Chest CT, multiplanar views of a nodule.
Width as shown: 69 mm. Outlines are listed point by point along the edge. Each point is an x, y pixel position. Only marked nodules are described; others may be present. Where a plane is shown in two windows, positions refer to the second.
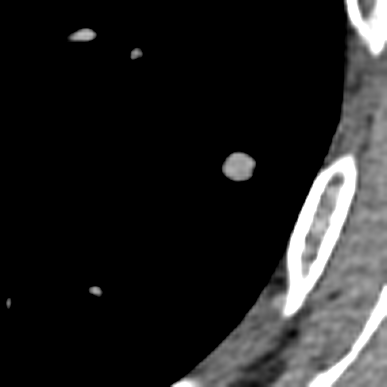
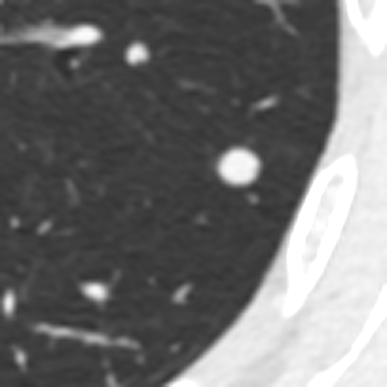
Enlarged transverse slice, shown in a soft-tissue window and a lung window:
There is a rounded solid nodule in the lung, subpleural, measuring about 8 mm. Its edge follows 221,160 220,183 227,189 254,189 264,180 265,167 256,156 233,152.
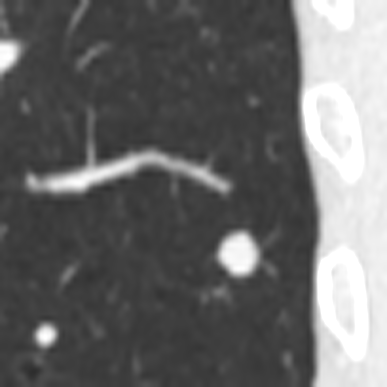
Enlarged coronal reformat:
A solid nodule is seen in the lung; it measures about 8 mm on this plane. Its outline runs through 229,233 221,242 221,257 234,273 251,273 262,256 254,236.
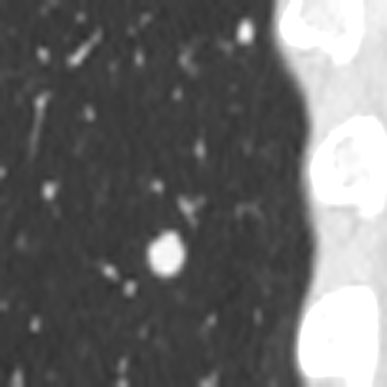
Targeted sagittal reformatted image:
There is a solid nodule in the lung, measuring about 8 mm. Its outline runs through 163,232 153,242 155,272 179,273 186,261 184,241 178,232.
Conclusion: Solid nodule in the lung. It is 8 mm at its widest and spans 8 mm craniocaudally.